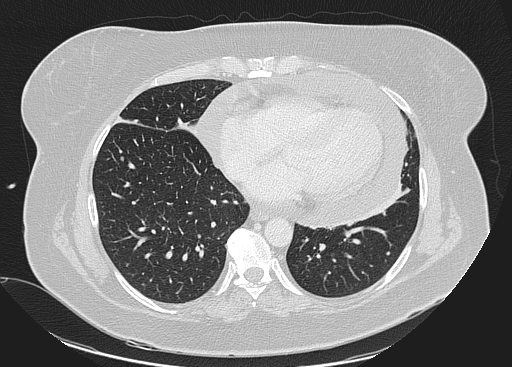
CT of the chest, contrast-enhanced, series of six axial images, cranial to caudal, lung window (level -450, width 1500 HU).
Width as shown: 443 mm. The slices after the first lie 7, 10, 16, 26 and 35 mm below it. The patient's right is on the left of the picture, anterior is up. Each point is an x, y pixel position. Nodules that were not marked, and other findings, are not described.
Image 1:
There is a nodule in the left lower lung, posteriorly, close to the pleura, measuring about 6 by 4 mm. It lies about 5 mm from the chest wall pleura. Position: (389, 254).
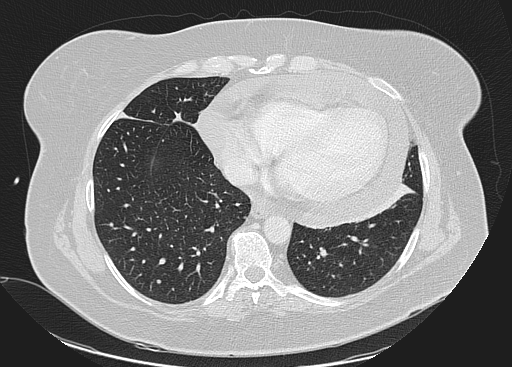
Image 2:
A nodule is seen in the lower zone of the right lung, posteriorly; it measures about 6 mm on this slice. Position: (158, 281).
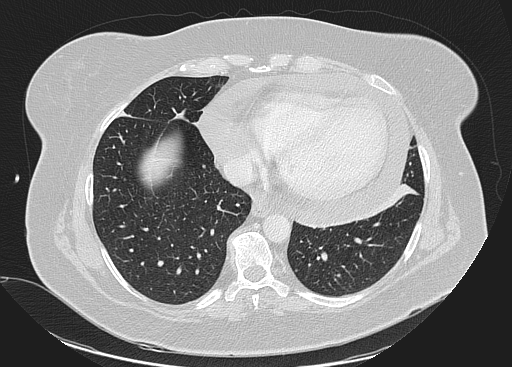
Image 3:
This slice shows two pulmonary nodules. (1) 4 mm nodule in the lower zone of the left lung, posteriorly, at (296, 270). (2) 5 mm nodule in the left lower zone, posteriorly, at (338, 276).
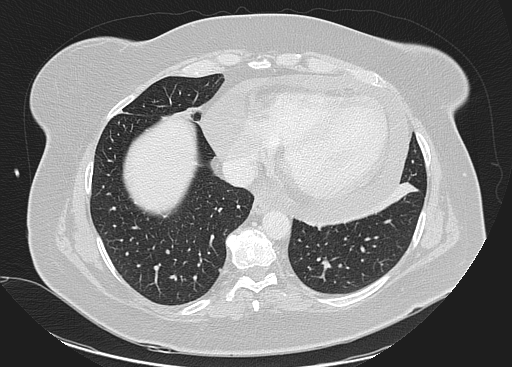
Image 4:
Nodule in the lower zone of the left lung, posteriorly, away from the chest wall, about 6 by 4 mm. Position: (340, 265).
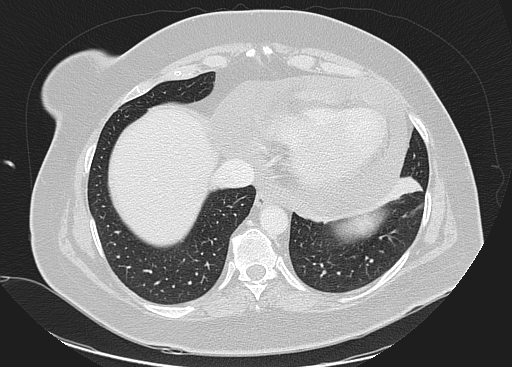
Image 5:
Nodule in the lower zone of the left lung, posterior, about 5 mm. It lies at (325, 272).
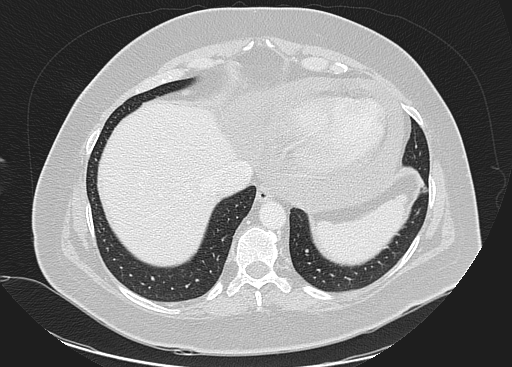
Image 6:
Nodule in the left lower lung, posteriorly, about 5 mm. Position: (307, 250).
IMPRESSION: Multiple pulmonary nodules in both lungs.